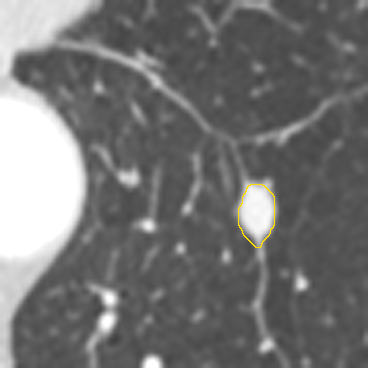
CT of the lungs, targeted transverse slice, lung window settings.
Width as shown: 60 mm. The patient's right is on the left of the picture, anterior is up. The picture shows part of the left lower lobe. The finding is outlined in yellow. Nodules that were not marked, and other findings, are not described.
Findings: Oval solid nodule in the left lower lobe, away from the chest wall, about 10 by 6 mm. It is dense throughout, with no ground-glass part.
Impression: Solid nodule in the left lower lobe, 10 mm.